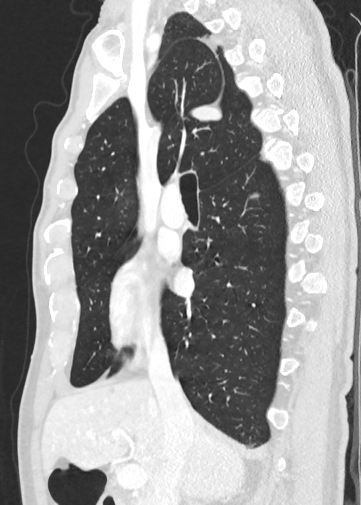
CT of the chest with intravenous contrast, sagittal reformat, lung window.
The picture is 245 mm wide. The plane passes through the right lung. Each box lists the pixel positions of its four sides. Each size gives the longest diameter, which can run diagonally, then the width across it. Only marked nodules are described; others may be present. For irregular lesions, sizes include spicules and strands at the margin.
FINDINGS: This plane shows a lesion of about 16 x 10 mm in the right upper lobe. Its bounding box is left=198, top=38, right=221, bottom=52.